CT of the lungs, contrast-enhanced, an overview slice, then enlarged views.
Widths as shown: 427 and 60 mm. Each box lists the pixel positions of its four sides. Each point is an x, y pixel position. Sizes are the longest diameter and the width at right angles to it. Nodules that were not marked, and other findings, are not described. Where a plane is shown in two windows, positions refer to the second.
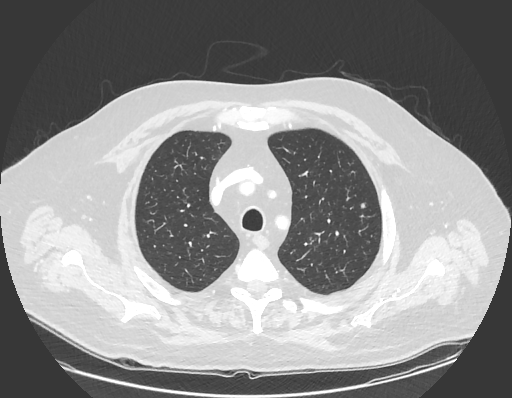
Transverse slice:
This slice shows a nodule of about 0.5 x 0.5 cm in the left upper lobe. It lies at (363, 205).
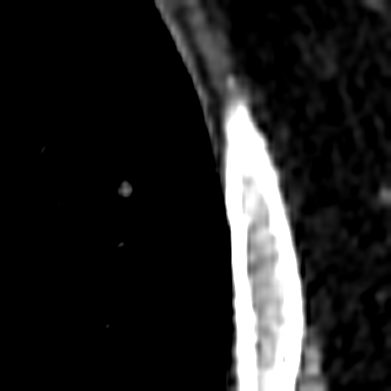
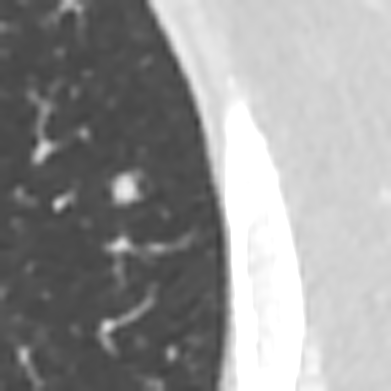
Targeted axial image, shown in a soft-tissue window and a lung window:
This slice shows a nodule of about 0.5 x 0.5 cm in the lung. Location on the image: left=111, top=174, right=140, bottom=205.
Impression: Nodule in the left upper lobe. It measures 0.5 x 0.5 cm on its widest slice and 5 mm from top to bottom, volume about 90 mm³.